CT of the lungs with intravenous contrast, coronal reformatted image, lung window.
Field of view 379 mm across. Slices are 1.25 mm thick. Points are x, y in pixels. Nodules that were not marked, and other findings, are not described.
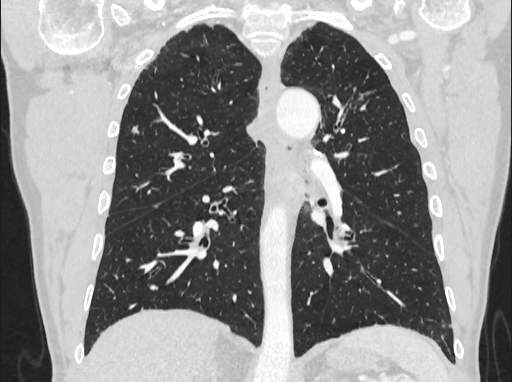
Description: A pulmonary nodule is seen in the right upper lobe; it measures about 0.6 x 0.5 cm on this plane. Location on the image: (136, 130).
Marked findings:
Pulmonary nodule in the right upper lobe, 0.6 cm.